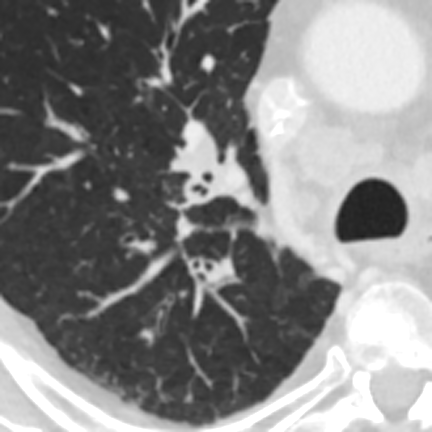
CT of the chest, seven enlarged axial slices from top to bottom, lung window settings.
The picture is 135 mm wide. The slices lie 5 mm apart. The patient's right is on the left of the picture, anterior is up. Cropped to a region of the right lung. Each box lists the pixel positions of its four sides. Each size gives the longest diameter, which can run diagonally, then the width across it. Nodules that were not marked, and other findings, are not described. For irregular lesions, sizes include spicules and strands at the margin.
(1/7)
This slice shows a solid mass of about 19 x 16 mm in the right lung. It is larger on the slices below. It lies within left=173, top=139, right=227, bottom=197.
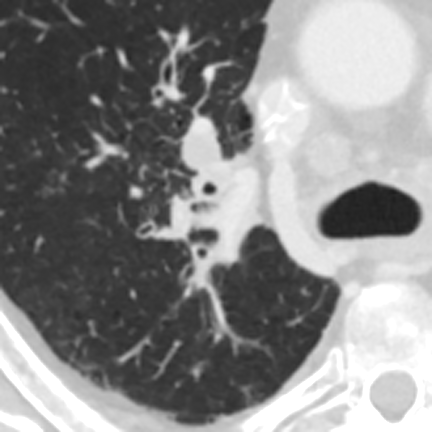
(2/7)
A solid mass is seen in the right lung; it measures about 20 x 11 mm on this slice. It is larger on the slices below. Location on the image: left=183, top=132, right=227, bottom=187.
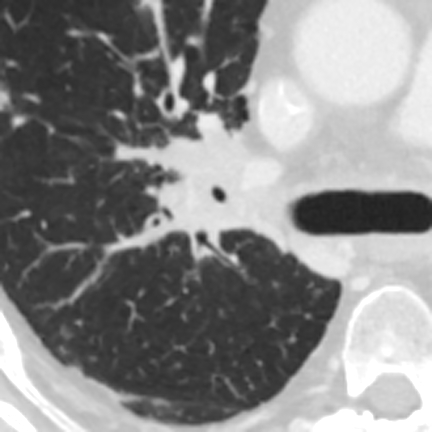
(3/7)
Irregular solid mass in the right lung, about 47 x 34 mm. Position: left=143, top=131, right=279, bottom=239.
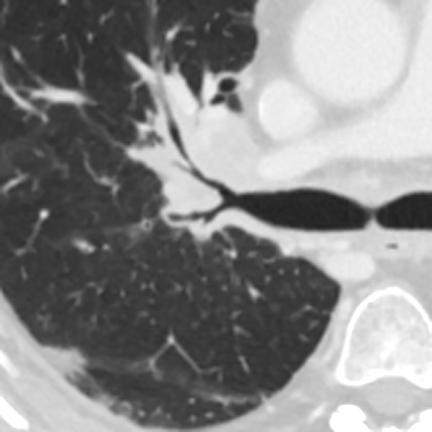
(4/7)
A solid mass is seen in the right lung; it measures about 39 x 20 mm in its largest part on this slice. It is cut in two separate parts on this slice. Position: left=170, top=103, right=265, bottom=188.
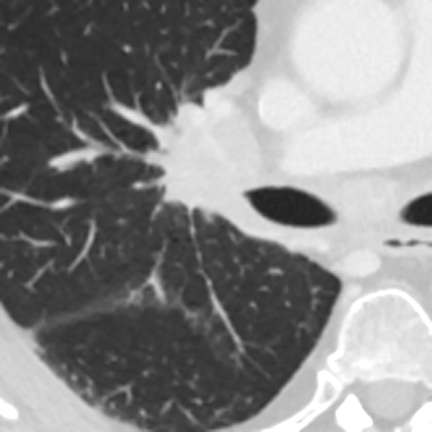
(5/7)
A solid mass is seen in the right lung; it measures about 49 x 34 mm on this slice. Its bounding box is left=157, top=99, right=274, bottom=237.
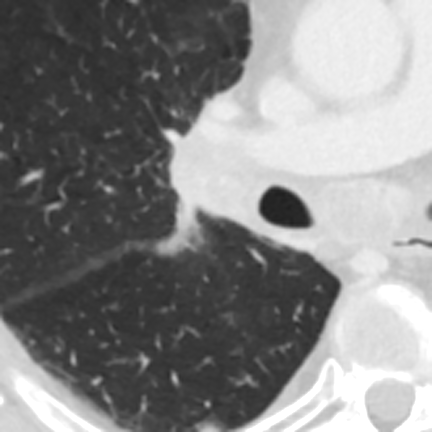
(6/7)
Solid mass in the right lung, about 38 x 26 mm. It lies within left=170, top=132, right=271, bottom=232.
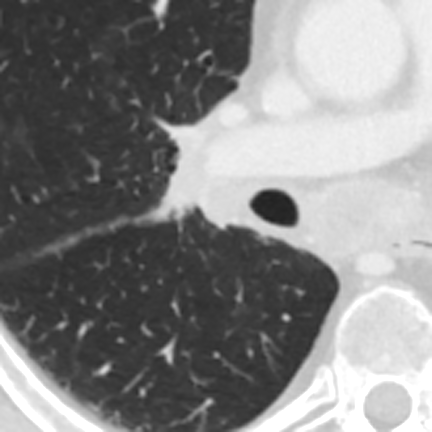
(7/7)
Solid mass in the right lung, about 33 x 24 mm. It is larger on the slices above. Position: left=168, top=139, right=254, bottom=222.
IMPRESSION: Solid mass in the right lung, up to 49 mm on these images.